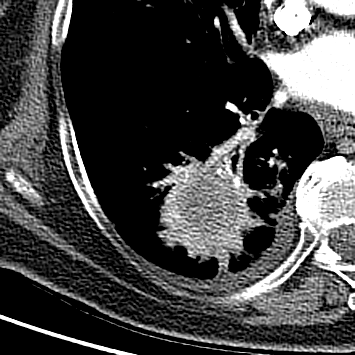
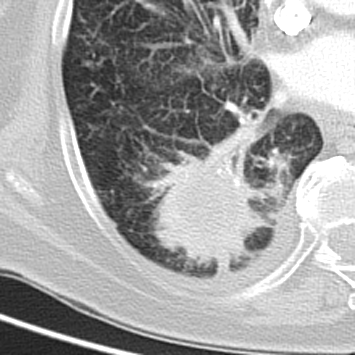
CT of the chest, magnified axial image, mediastinal window, then lung window.
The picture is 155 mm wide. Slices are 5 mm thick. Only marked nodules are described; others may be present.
- Findings: A solid mass is seen in the lung; it measures about 5.2 x 4.7 cm on this slice.
- Appearance: On the soft-tissue window it remains visible, about 60 HU.
- Impression: 5.2 cm solid mass in the lung. A lung mass over 3 cm is treated as cancer until proven otherwise and usually needs PET/CT and tissue sampling.